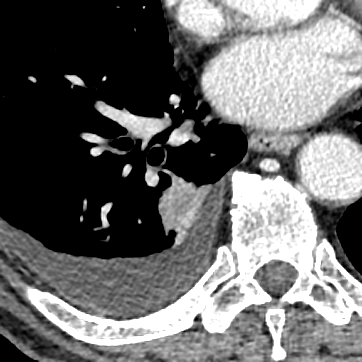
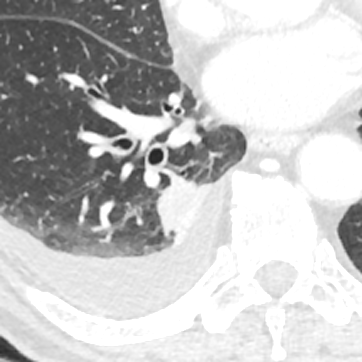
Thoracic CT, magnified transverse slice, shown in a soft-tissue window and a lung window.
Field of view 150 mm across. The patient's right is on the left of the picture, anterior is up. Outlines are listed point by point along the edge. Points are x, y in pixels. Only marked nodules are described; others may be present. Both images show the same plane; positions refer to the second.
- Findings: A solid nodule is seen in the lung; it measures about 2.9 x 1.8 cm on this slice.
- Appearance: It is of soft-tissue attenuation, about 90 HU.
- Position: 213,184 194,185 174,177 172,187 162,195 160,207 165,233 168,235 174,230 177,235 176,243 182,243 208,194 213,189.
- Impression: Solid nodule in the lung, 2.9 cm.